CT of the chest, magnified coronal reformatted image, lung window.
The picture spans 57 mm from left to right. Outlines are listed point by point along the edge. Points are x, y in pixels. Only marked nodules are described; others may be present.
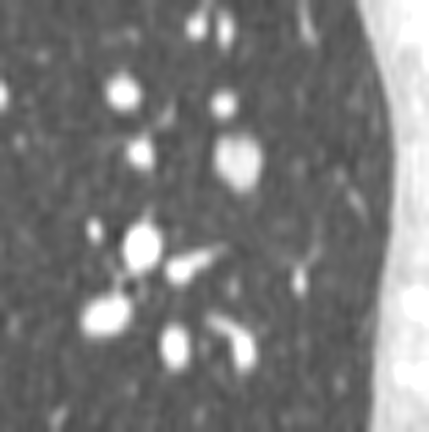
FINDINGS: A solid nodule is seen in the lung; it measures about 8 mm on this plane. It is dense throughout, with no ground-glass part. Outline: (224, 137) (221, 176) (248, 196) (262, 177) (262, 141).
IMPRESSION: 8 mm solid nodule in the lung.